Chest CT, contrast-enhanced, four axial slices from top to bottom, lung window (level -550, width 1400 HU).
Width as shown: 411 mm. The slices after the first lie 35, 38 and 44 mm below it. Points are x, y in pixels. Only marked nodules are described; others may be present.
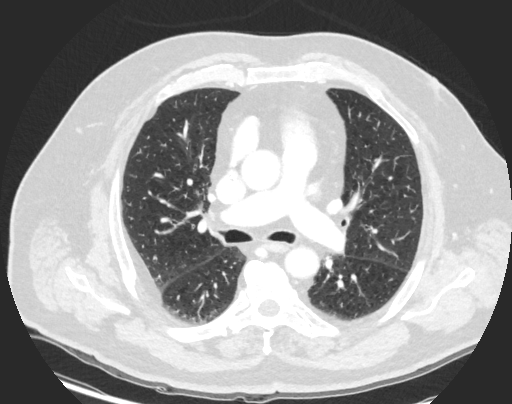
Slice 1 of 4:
No marked nodule on this slice.
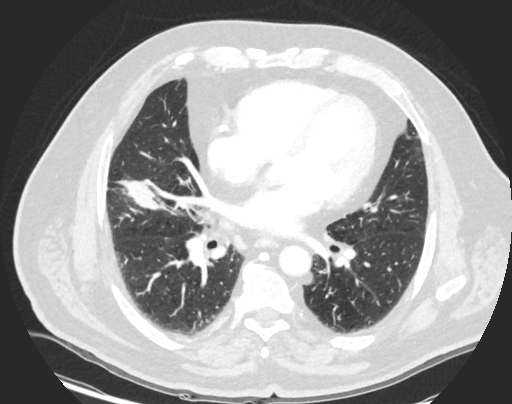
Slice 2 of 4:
This slice shows a solid mass of about 40 x 18 mm in the right lung, peripheral. It is of uniform soft-tissue density and hides the vessels within it. It lies at (138, 190).
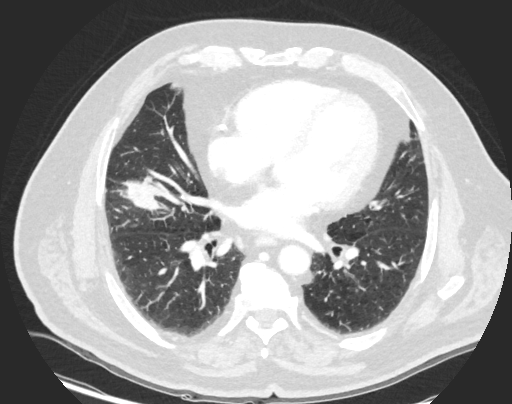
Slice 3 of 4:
The mass measures about 34 x 18 mm here. Position: (140, 195).
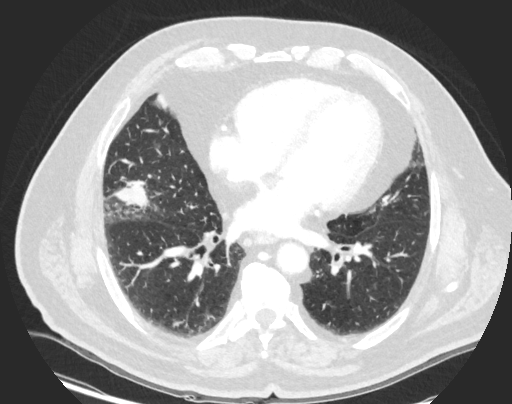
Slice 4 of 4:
It measures about 27 x 16 mm on this slice. It lies at (136, 196).
IMPRESSION: Solid mass in the right lung, up to 40 mm on these images.